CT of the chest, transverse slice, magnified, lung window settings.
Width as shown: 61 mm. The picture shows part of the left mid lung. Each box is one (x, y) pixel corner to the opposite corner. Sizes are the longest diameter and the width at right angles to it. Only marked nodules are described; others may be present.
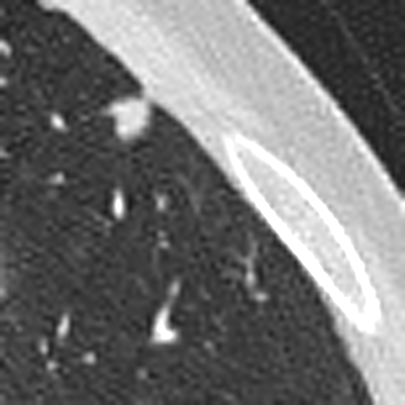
Solid lung nodule in the mid zone of the left lung, about 0.8 x 0.5 cm. It lies within (116, 100) to (151, 146).